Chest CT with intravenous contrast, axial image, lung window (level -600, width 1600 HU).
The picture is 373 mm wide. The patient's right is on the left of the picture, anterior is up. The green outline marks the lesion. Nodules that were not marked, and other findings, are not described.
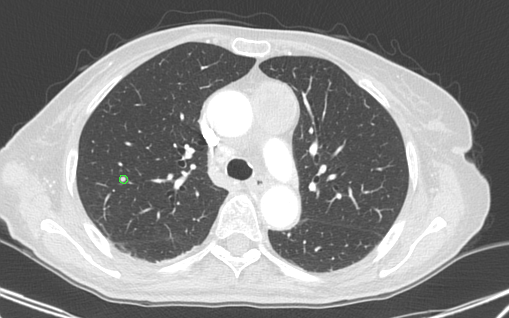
Description: Nodule in the right upper lobe, away from the chest wall, about 5 mm.
Impression: Right upper lobe: nodule, 5 mm.